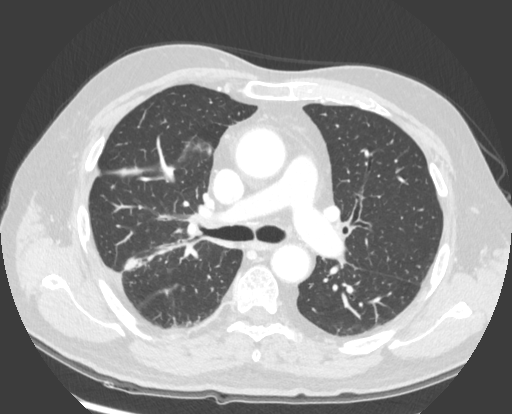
Thoracic CT, contrast-enhanced, five axial slices from top to bottom, lung window (level -600, width 1600 HU).
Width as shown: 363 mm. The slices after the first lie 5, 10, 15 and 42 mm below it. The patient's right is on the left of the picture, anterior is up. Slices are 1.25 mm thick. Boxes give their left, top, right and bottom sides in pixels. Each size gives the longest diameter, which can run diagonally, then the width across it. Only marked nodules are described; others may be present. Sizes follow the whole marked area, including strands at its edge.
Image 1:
This slice shows a solid nodule of about 11 x 6 mm in the right lung. Position: left=125, top=260, right=138, bottom=270.
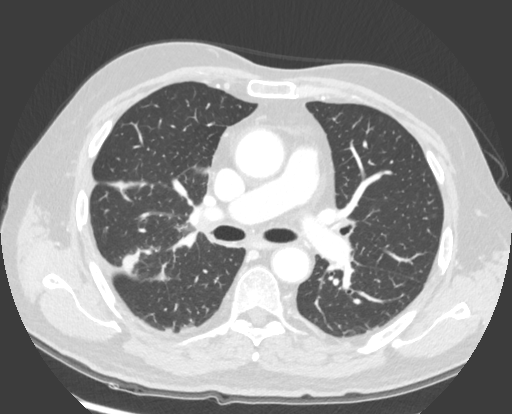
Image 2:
This slice shows a solid nodule of about 15 x 10 mm in the right lung. It lies within left=123, top=255, right=137, bottom=274.
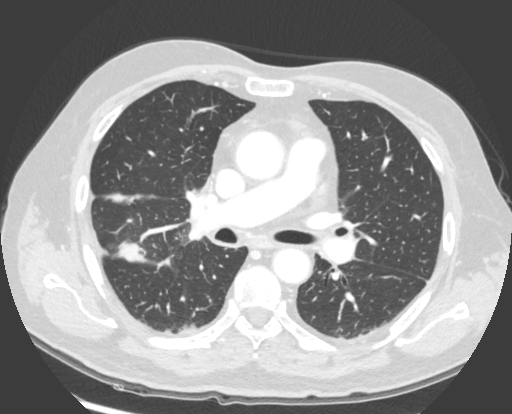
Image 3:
This slice shows two pulmonary nodules. (1) 11 x 7 mm solid nodule in the right lung, subpleural, within left=113, top=195, right=127, bottom=203. (2) 23 x 16 mm solid nodule in the right lung, peripheral, within left=117, top=241, right=146, bottom=262.
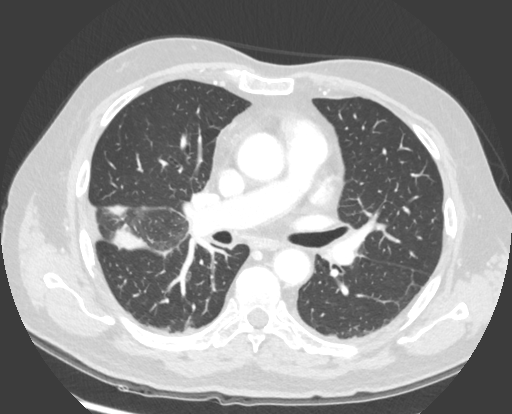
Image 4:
This slice shows two pulmonary nodules. (1) 11 x 7 mm solid nodule in the right lung, subpleural, within left=110, top=207, right=125, bottom=216. (2) 22 x 18 mm solid nodule in the right lung, subpleural, within left=114, top=223, right=145, bottom=249.
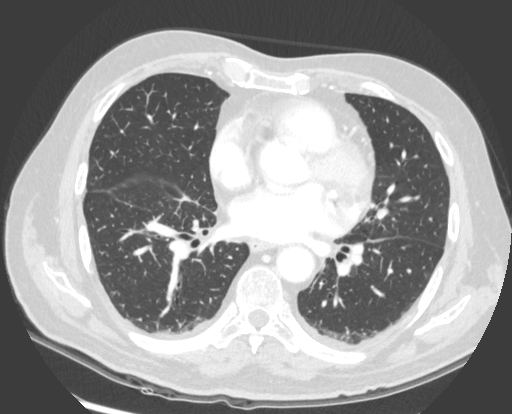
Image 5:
No marked nodule on this slice.
Conclusion: These slices show multiple nodules in the right lung.